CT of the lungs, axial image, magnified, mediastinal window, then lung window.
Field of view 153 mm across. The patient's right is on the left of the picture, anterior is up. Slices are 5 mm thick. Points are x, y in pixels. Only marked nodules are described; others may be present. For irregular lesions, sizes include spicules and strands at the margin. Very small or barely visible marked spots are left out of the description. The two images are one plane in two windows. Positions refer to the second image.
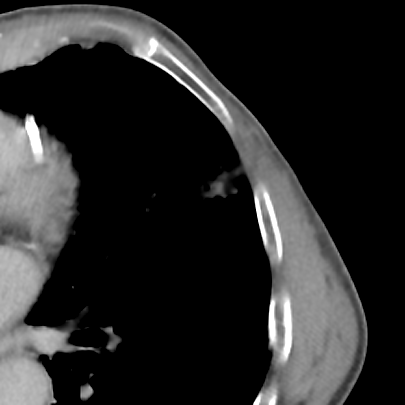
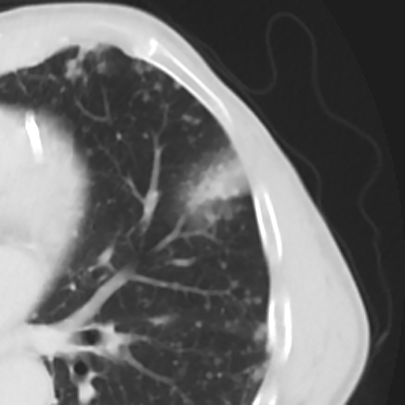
Description: This slice shows at least nine lesions. (1) 21 x 14 mm irregular nodule or cluster of touching nodules, abutting the pleura, at (74, 69). (2) 11 x 5 mm nodule, against the costal pleura, at (142, 67). (3) 4 mm nodule, at (146, 98). (4) Nodule, 6 x 4 mm, close to the pleura, at (158, 85). (5) 5 x 3 mm nodule, abutting the pleura, at (176, 86). (6) Nodule, 9 x 4 mm, at (188, 118). (7) 36 x 25 mm mass, abutting the pleura, at (211, 195). (8) Nodule, 9 x 5 mm, in contact with the chest wall pleura, at (257, 375). (9) 8 x 5 mm nodule, at (263, 331).
Conclusion: Multiple pulmonary lesions, up to 36 mm here.